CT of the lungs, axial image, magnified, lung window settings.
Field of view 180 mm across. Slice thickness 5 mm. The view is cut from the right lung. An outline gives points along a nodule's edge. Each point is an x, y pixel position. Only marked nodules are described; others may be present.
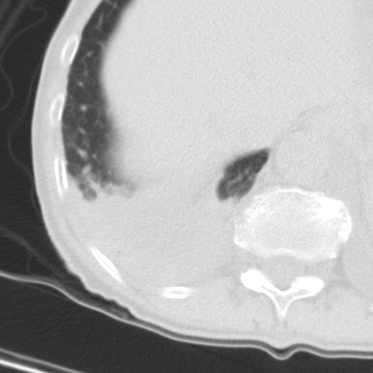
A solid lesion is seen in the right lung; it measures about 8.8 x 5.8 cm on this slice. Outline: 69,178 87,232 139,280 187,284 231,257 232,201 219,199 212,183 192,203 159,184 132,194 90,180 88,200.